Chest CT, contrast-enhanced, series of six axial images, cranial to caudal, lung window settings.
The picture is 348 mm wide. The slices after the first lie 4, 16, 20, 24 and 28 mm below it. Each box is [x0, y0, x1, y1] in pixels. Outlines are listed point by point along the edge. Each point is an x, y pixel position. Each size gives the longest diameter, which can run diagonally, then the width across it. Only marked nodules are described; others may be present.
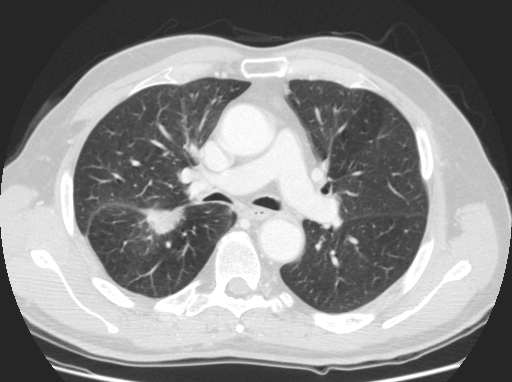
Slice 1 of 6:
Solid lung mass in the right lung, about 3.2 x 1.8 cm. Its outline runs through 186,206 177,208 173,211 160,211 140,208 156,233 164,233 168,230 174,229 179,224 186,209.
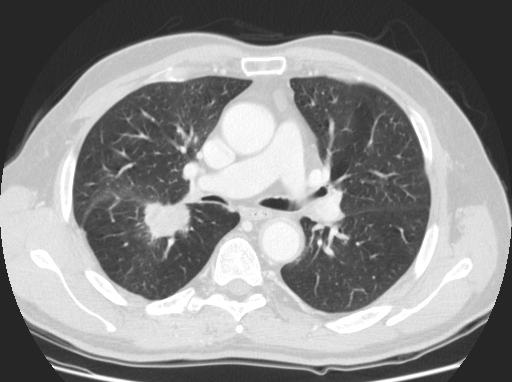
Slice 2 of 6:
This slice shows a solid lung mass of about 3.2 x 3.1 cm in the right lung. Its edge follows 149,203 146,209 146,219 155,238 172,234 176,230 185,231 189,228 189,220 183,203 176,204 172,207 162,207 159,202.
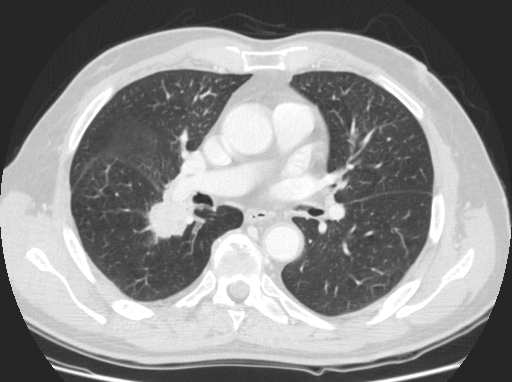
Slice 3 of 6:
Solid lung mass in the right lung, about 3.5 x 2.7 cm. It is dense throughout, with no ground-glass part. Its outline runs through 149,211 149,226 151,231 156,236 181,235 189,218 193,215 195,206 193,204 174,204 161,202 155,205.
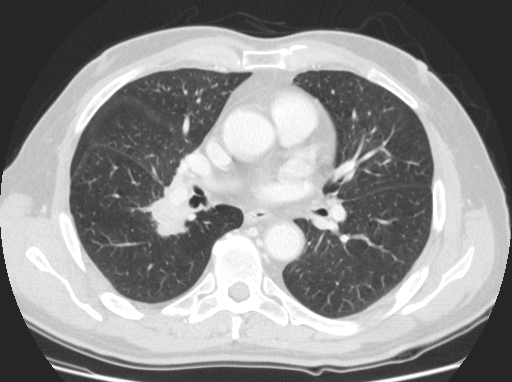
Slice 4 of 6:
A solid lung mass is seen in the right lung; it measures about 3.1 x 2.6 cm on this slice. Outline: 149,207 148,209 152,211 153,218 159,223 157,230 160,234 176,234 189,229 184,222 188,215 188,210 184,205 176,205 165,197.
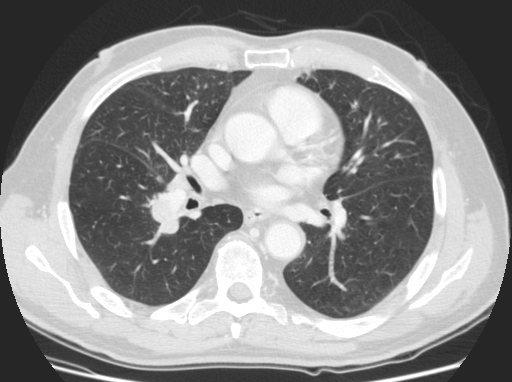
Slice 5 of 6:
A solid lung mass is seen in the right lung; it measures about 3.0 x 2.3 cm on this slice. Its outline runs through 167,191 164,193 158,193 153,197 151,201 151,214 153,218 160,224 157,234 166,232 176,232 178,230 177,211 172,197.
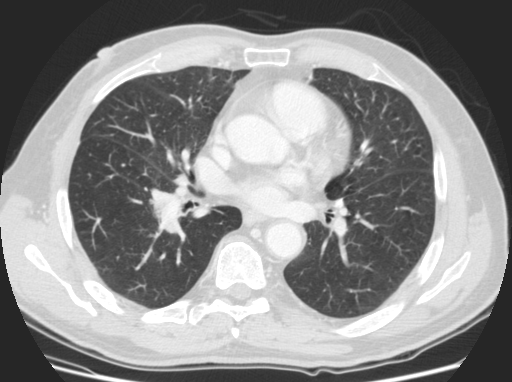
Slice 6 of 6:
This slice shows a solid pulmonary nodule of about 1.4 x 0.9 cm in the right lung. Its bounding box is [154, 201, 167, 219].
Summary: Solid lung mass in the right lung, up to 3.5 cm on these images.